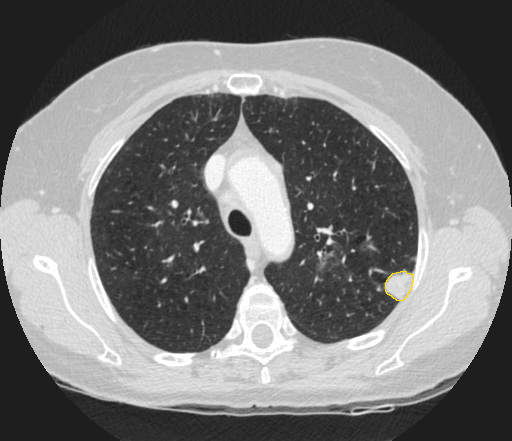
CT of the chest, transverse slice through the upper lungs, lung window.
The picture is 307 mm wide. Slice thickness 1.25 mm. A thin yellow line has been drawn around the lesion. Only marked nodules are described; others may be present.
There is a solid nodule in the left upper lung, posterior, against the costal pleura, measuring about 18 by 16 mm. It is dense throughout, with no ground-glass part.